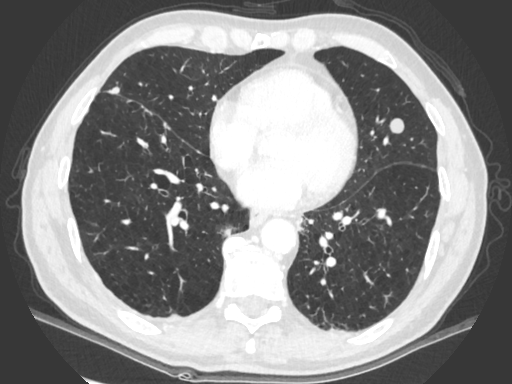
Thoracic CT, contrast-enhanced, axial slice at the level of the lower lung zones, lung window.
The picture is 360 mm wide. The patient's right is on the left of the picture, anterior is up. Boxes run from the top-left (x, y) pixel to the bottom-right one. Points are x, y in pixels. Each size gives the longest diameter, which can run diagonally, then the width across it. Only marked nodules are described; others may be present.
Description: This slice shows two pulmonary nodules. (1) 4 mm nodule in the right lower lung, anteriorly, at (115, 90). (2) Solid nodule, 10 x 9 mm, in the left lower lung, anteriorly, away from the chest wall, within (391, 119) to (403, 132).
IMPRESSION: Two pulmonary nodules, one in each lung, the largest 10 mm on this slice.